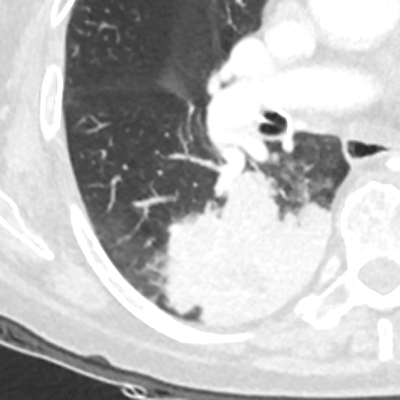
CT of the chest, targeted axial image, lung window (level -550, width 1400 HU).
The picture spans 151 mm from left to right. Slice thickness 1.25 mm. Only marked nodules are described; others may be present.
Findings: Solid mass in the lung, about 7.1 x 5.2 cm.
IMPRESSION: 7.1 cm solid mass in the lung.